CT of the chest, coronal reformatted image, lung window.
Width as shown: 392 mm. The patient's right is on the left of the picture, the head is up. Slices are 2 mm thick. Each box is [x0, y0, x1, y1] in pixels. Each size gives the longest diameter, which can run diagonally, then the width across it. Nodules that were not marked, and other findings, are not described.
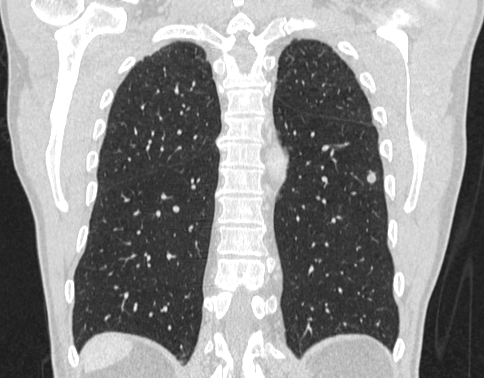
Findings: There is a solid nodule in the left mid zone, measuring about 10 x 8 mm. Its bounding box is [368, 173, 376, 183].